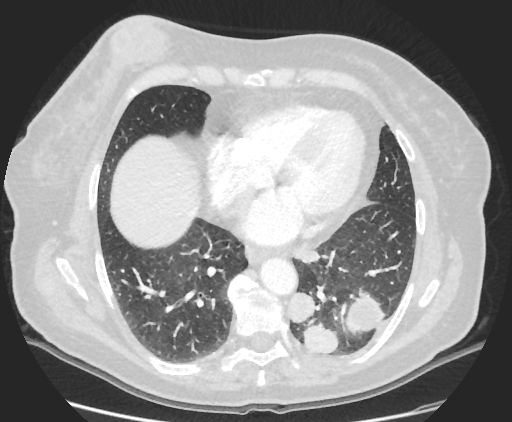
CT of the chest, an overview slice, then enlarged views.
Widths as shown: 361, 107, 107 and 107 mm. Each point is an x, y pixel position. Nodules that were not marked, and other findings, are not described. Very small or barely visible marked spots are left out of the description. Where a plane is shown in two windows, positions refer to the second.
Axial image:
This slice shows four pulmonary nodules. (1) Solid nodule, 23 by 18 mm, in the left lower lobe, posterior, at (301, 305). (2) 13 by 9 mm solid nodule in the left lower lobe, at (310, 257). (3) Solid nodule, 26 by 21 mm, in the left lower lobe, posterior, at (319, 340). (4) 29 by 25 mm solid nodule in the left lower lobe, posteriorly, at (365, 313).
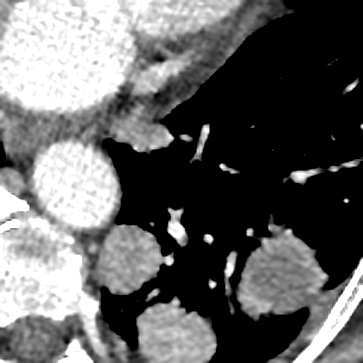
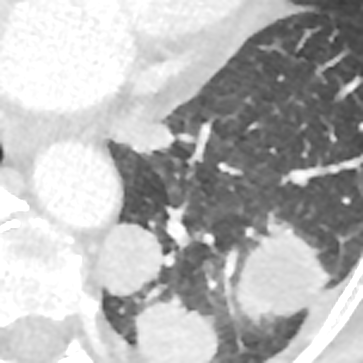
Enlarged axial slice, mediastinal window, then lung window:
This slice shows at least three nodules. (1) 23 by 18 mm solid nodule in the left lower lobe, at (130, 255). (2) Solid nodule, 13 by 9 mm, in the left lung, at (150, 140). (3) Solid nodule, 29 by 25 mm, in the left lung, at (283, 274).
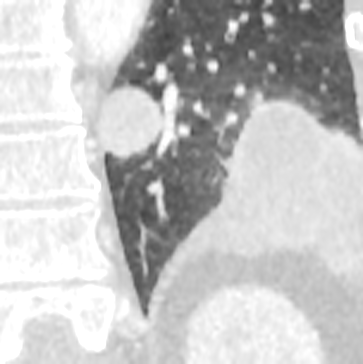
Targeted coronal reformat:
This plane shows a solid nodule of about 22 by 19 mm in the left lower lobe.
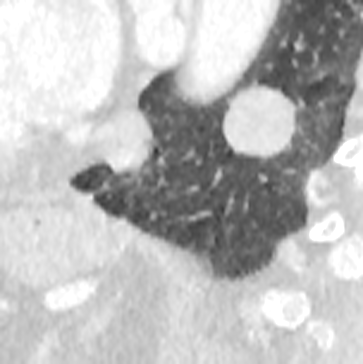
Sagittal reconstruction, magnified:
This plane shows two pulmonary nodules. (1) Solid nodule, 16 by 12 mm, in the left lung, at (133, 137). (2) 23 by 22 mm solid nodule in the left lower lobe, at (260, 122).
Conclusion: These slices show multiple nodules in the left lung.